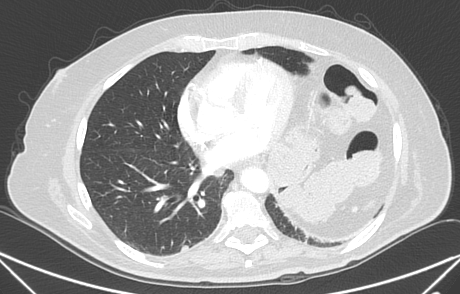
CT of the lungs, contrast-enhanced, axial slice at the level of the lower lung zones, lung window (level -600, width 1600 HU).
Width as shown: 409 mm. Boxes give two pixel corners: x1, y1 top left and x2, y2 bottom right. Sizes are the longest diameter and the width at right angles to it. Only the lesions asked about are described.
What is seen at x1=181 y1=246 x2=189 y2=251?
Oval solid nodule in the right lower lobe, posteriorly, about 8 x 5 mm. It is of uniform soft-tissue density and hides the vessels within it.